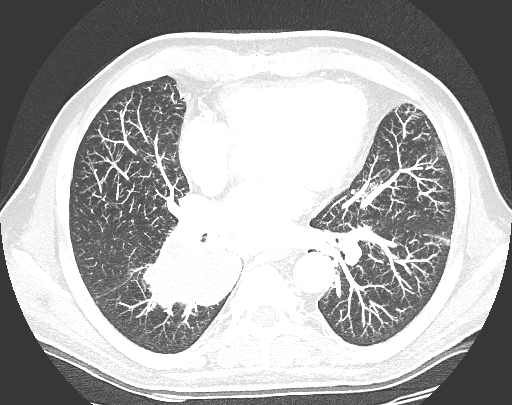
CT of the lungs, 10 mm axial MIP, lung window (level -600, width 1500 HU).
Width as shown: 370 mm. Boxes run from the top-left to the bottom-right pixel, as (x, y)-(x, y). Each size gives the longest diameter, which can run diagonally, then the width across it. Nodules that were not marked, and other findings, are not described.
Description: This projection shows a solid mass of about 72 by 60 mm in the mid zone of the right lung. Location on the image: (144, 234)-(241, 317).
IMPRESSION: Right mid lung: solid mass, 72 mm.